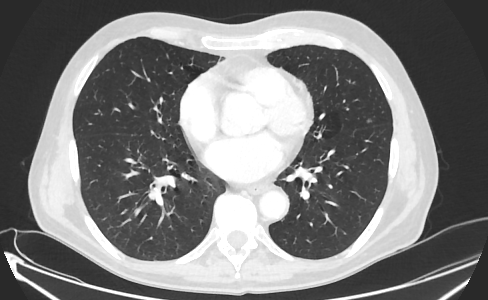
CT of the chest, axial image at the level of the lower lung zones, lung window (level -550, width 1400 HU).
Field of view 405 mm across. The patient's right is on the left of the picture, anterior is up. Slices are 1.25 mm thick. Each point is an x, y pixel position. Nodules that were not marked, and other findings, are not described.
On this image: This slice shows a pulmonary nodule of about 5 mm in the left lower lung, away from the chest wall. Location on the image: (369, 120).
Impression: 5 mm pulmonary nodule in the left lower lung.